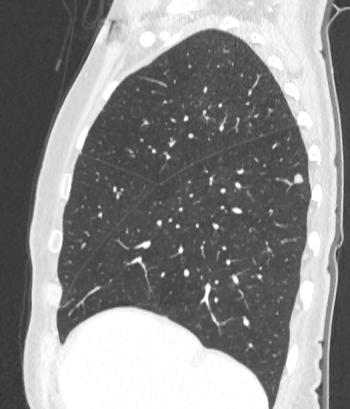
Chest CT, sagittal reformatted image, lung window (level -600, width 1500 HU).
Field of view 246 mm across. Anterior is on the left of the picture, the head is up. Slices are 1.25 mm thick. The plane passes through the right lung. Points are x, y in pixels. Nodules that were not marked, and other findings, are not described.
Description: There is a solid nodule in the right lung, posterior, measuring about 0.6 x 0.6 cm. Position: (298, 178).
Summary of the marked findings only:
Right lung: solid nodule, 0.6 cm.